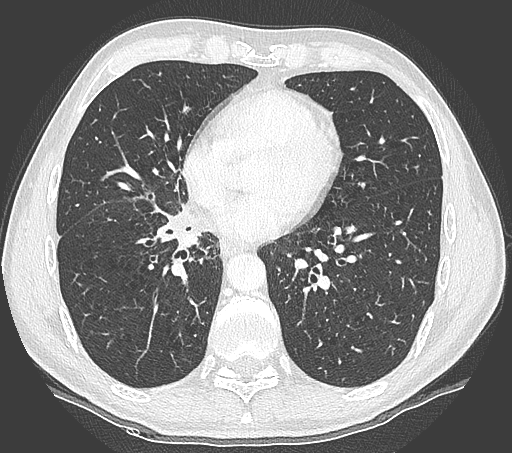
CT of the chest, axial slice, lung window.
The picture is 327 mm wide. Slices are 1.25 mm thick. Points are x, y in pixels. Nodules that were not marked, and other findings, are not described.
Findings: There is a solid mass in the right lung, measuring about 2.9 x 2.8 cm. Position: (187, 227).